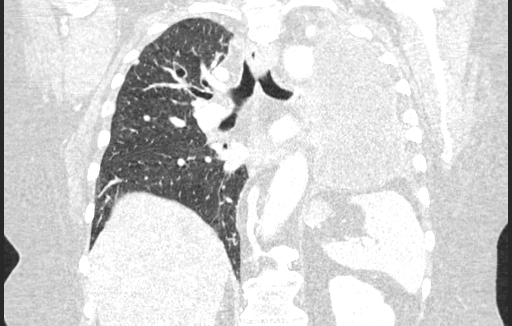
Chest CT with intravenous contrast, coronal reconstruction, lung window settings.
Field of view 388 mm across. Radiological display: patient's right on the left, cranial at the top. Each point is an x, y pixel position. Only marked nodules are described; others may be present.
There is a nodule in the right lung, measuring about 4 mm. It lies at (137, 61).